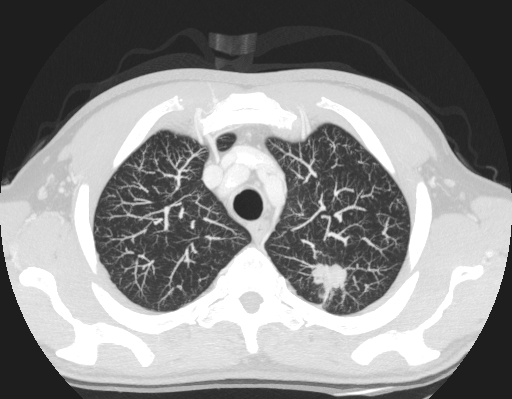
CT of the chest, contrast-enhanced, 11 mm axial MIP, lung window settings.
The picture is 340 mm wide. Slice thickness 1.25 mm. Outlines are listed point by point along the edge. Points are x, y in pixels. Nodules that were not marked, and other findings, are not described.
Description: This projection shows a solid nodule of about 25 by 22 mm in the upper zone of the left lung, posteriorly. Its edge follows (343, 266) (339, 264) (332, 266) (326, 264) (313, 268) (311, 271) (311, 275) (317, 277) (315, 283) (324, 287) (325, 295) (332, 289) (341, 288) (344, 285) (347, 272).
IMPRESSION: Solid nodule in the left upper lung, 25 mm.